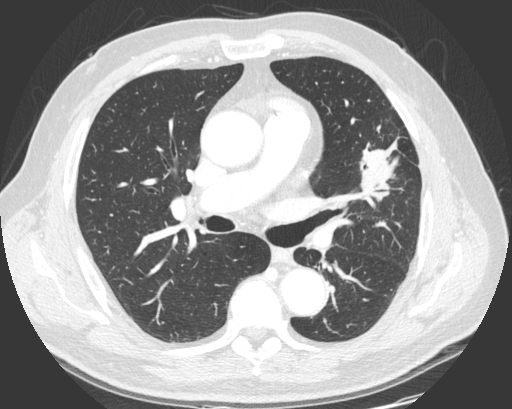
Chest CT with intravenous contrast, whole-chest slice followed by magnified views.
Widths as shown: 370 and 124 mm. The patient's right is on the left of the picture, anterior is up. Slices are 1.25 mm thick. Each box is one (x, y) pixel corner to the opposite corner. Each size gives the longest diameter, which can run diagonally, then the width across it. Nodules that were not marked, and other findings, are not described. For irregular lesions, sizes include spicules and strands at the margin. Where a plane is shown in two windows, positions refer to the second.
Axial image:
This slice shows an irregularly shaped solid lung mass of about 50 x 28 mm in the left lung. It lies within (361, 141) to (396, 205).
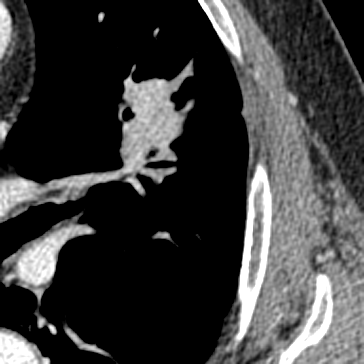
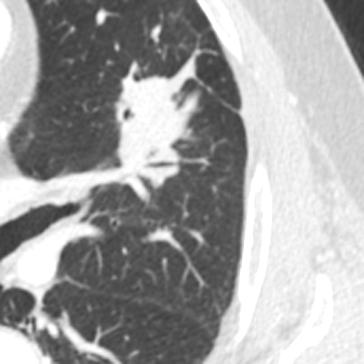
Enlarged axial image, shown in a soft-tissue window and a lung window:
There is an irregularly shaped solid lung mass in the left lung, measuring about 50 x 28 mm. It is of soft-tissue attenuation, about 100 HU. Its bounding box is (119, 60) to (194, 195).
Summary: Solid lung mass in the left lung, up to 50 mm on these images.